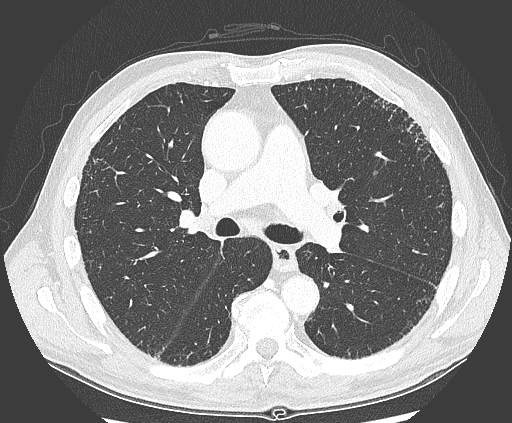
Chest CT with intravenous contrast, transverse slice, lung window.
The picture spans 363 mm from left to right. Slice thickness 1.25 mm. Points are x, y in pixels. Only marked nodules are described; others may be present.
This slice shows a nodule of about 5 mm in the mid zone of the left lung, surrounded by aerated lung. It lies at (375, 173).